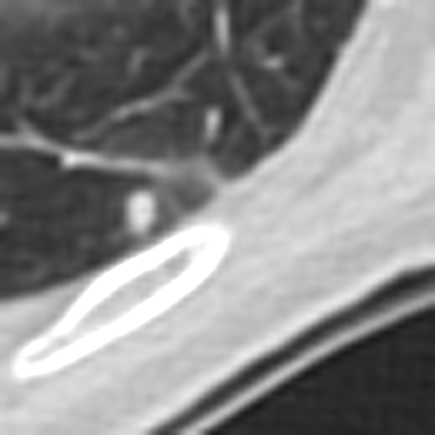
CT of the lungs, four magnified axial slices from top to bottom, lung window settings.
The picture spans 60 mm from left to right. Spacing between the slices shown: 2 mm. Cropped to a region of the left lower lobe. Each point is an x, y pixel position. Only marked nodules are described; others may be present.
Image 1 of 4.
Solid lung nodule in the left lower lobe, about 0.6 x 0.4 cm. Position: (147, 213).
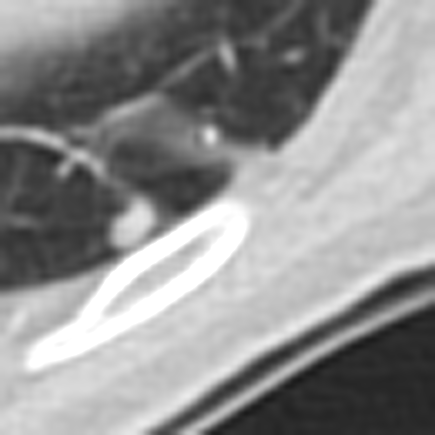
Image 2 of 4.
Solid lung nodule in the left lower lobe, against the costal pleura, about 0.6 x 0.5 cm. It is of uniform soft-tissue density and hides the vessels within it. It lies at (143, 224).
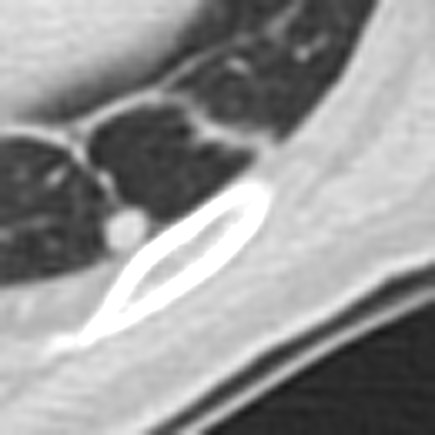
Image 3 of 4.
Solid lung nodule in the left lower lobe, in contact with the chest wall pleura, about 0.7 x 0.6 cm. It lies at (128, 235).
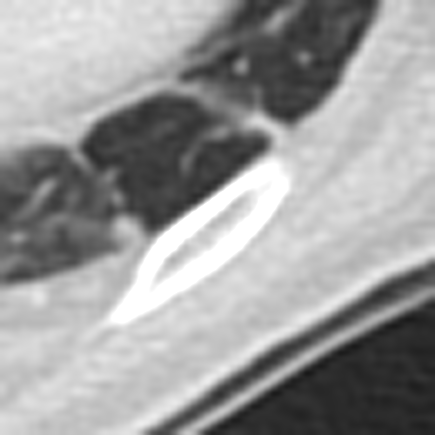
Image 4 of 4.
Solid lung nodule in the left lower lobe, about 0.5 x 0.4 cm. Position: (126, 233).
Impression: Solid lung nodule in the left lower lobe. It is 0.7 x 0.6 cm at its widest and spans 8 mm craniocaudally.